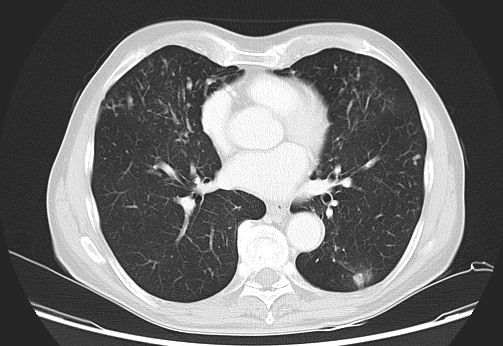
Chest CT with intravenous contrast, transverse slice, lung window (level -500, width 1500 HU).
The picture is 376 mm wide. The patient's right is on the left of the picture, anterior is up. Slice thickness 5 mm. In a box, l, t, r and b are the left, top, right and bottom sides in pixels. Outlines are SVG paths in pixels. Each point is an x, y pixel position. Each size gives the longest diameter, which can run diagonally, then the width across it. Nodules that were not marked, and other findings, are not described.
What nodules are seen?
This slice shows four pulmonary nodules. (1) 4 mm nodule in the right lung, anteriorly, at (116, 114). (2) 8 x 5 mm nodule in the right lung, anteriorly, at (130, 100). (3) 7 x 4 mm nodule, anteriorly, within l=205, t=78, r=213, b=83. (4) Nodule, 16 x 12 mm, in the left lung, posterior, outline M370 270L368 269L362 270L353 275L351 278L356 285L362 286L370 279L371 277Z.